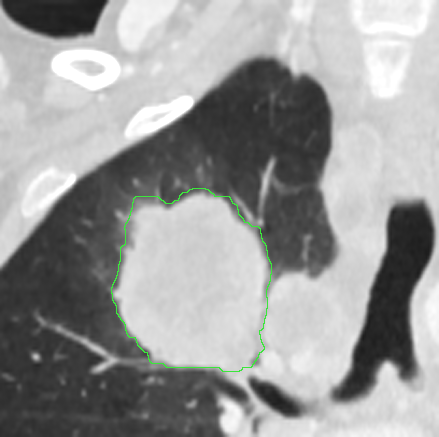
CT of the lungs, coronal reconstruction, magnified, lung window (level -450, width 1500 HU).
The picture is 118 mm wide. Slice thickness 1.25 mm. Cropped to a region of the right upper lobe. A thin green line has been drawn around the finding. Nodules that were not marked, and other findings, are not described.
- Findings: There is a solid mass in the right upper lobe, measuring about 54 x 44 mm.
- Impression: Right upper lobe: solid mass, 54 mm.